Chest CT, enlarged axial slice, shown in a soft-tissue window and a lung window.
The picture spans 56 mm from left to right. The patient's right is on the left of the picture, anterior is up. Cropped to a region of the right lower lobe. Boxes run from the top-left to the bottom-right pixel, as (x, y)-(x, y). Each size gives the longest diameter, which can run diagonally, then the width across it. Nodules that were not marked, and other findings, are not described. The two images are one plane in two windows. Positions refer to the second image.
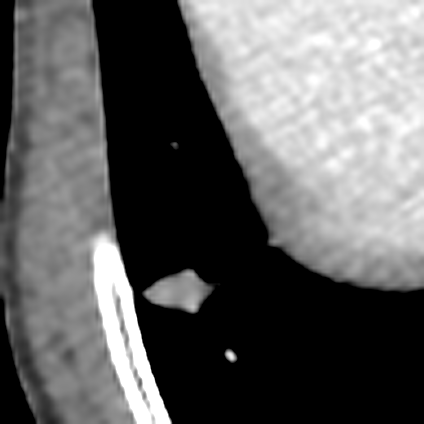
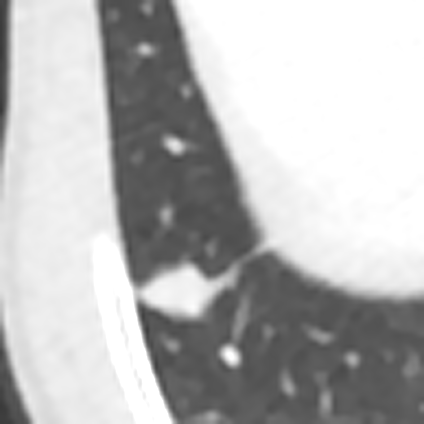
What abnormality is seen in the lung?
Solid lung nodule in the right lower lobe, abutting the pleura, about 0.9 x 0.8 cm.
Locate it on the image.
Position: (146, 262)-(209, 322).